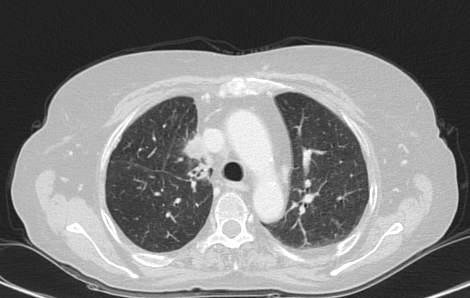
Thoracic CT, contrast-enhanced, transverse slice, lung window settings.
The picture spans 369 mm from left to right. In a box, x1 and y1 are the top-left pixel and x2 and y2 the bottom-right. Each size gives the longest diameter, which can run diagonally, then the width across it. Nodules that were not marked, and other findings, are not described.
On this image: There is a solid mass in the right lung, measuring about 20 by 17 mm. It lies within x1=184 y1=135 x2=205 y2=160.